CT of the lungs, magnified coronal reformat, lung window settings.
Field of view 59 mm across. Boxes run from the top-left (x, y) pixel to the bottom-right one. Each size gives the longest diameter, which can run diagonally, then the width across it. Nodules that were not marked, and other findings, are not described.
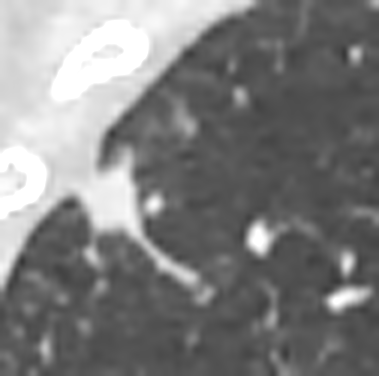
FINDINGS: There is a solid nodule in the lung, measuring about 1.1 x 1.0 cm. Location on the image: (79, 176) to (143, 231).